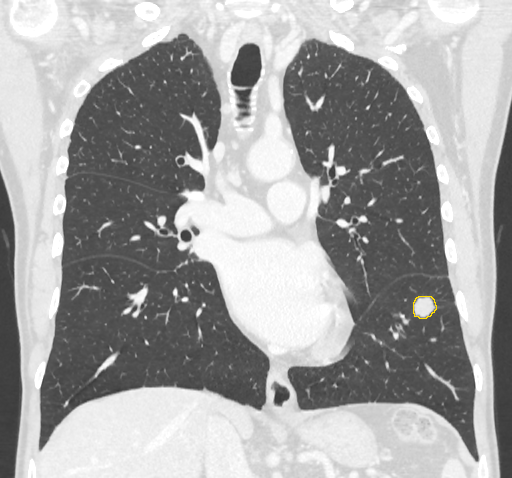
Chest CT, coronal reformatted image, lung window (level -600, width 1600 HU).
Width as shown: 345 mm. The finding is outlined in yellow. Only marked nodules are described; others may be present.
Findings: Solid pulmonary nodule in the left lower zone, about 1.6 x 1.4 cm.
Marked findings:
Lower zone of the left lung: solid pulmonary nodule, 1.6 cm.